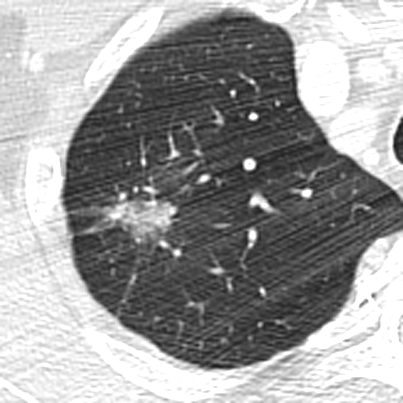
CT of the lungs, targeted transverse slice, lung window.
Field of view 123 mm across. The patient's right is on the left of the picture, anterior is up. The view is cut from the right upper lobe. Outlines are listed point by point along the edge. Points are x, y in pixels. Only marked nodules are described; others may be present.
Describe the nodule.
This slice shows a solid mass of about 22 x 15 mm in the right upper lobe. It is larger on the slices above.
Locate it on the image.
Its edge follows 103,210 104,218 113,227 131,230 142,245 164,239 176,214 176,208 171,202 156,197 118,197.